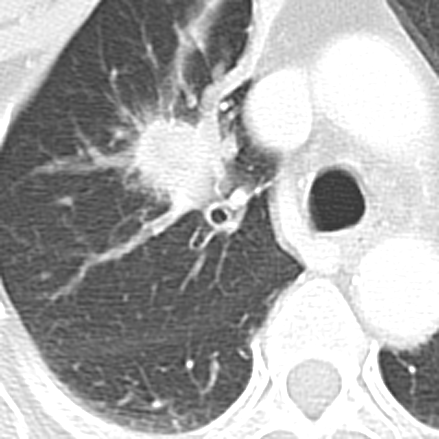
Chest CT, axial image, magnified, lung window.
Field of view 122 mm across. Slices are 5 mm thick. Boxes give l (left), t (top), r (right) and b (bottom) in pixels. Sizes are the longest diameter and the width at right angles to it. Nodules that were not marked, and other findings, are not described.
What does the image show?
This slice shows a solid mass of about 2.7 x 2.2 cm in the lung.
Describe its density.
It is of uniform soft-tissue density and hides the vessels within it.
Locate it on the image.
Its bounding box is l=133, t=118, r=217, b=203.